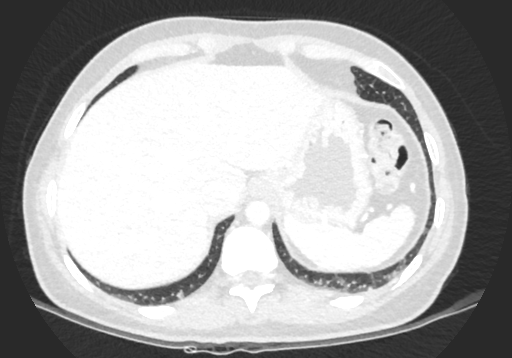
CT of the chest with intravenous contrast, axial slice, lung window settings.
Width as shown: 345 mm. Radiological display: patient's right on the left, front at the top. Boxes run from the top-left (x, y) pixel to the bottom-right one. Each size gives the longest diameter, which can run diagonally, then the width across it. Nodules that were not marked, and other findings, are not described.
{"findings": "This slice shows two pulmonary nodules. (1) Lung nodule, 6 mm, in the lower zone of the right lung, posteriorly, within (177, 291) to (184, 299). (2) Lung nodule, 4 x 2 mm, in the lower zone of the left lung, posteriorly, against the costal pleura, within (367, 287) to (373, 290).", "impression": "Multiple pulmonary nodules in both lungs, up to 6 mm here."}